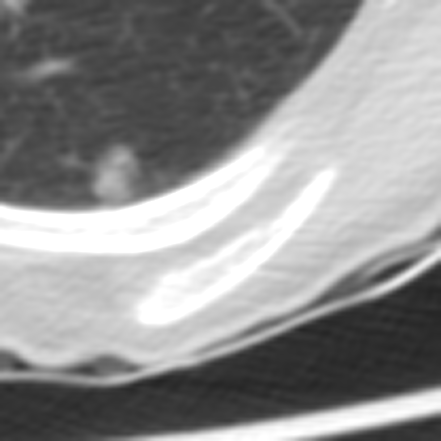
CT of the lungs, transverse slice, magnified, lung window.
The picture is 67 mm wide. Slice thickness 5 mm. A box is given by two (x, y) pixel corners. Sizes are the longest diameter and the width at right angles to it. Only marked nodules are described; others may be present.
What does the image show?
Solid nodule in the lung, against the costal pleura, about 9 x 7 mm.
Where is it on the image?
Its bounding box is (93, 148)-(139, 203).